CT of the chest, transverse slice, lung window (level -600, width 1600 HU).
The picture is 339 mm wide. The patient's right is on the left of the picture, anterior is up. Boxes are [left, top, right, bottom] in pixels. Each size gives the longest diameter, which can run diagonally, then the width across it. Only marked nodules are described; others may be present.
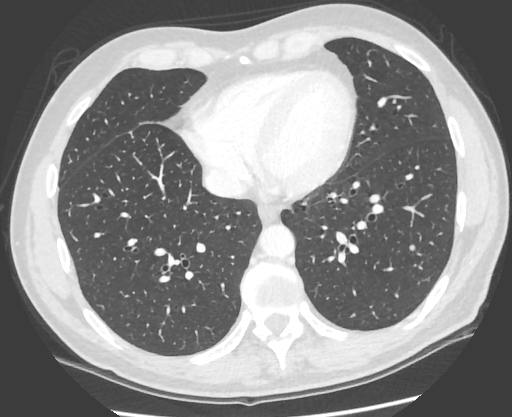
{"findings": "Pulmonary nodule in the lower zone of the left lung, away from the chest wall, about 6 mm.", "position": "It lies within [409, 244, 416, 251]."}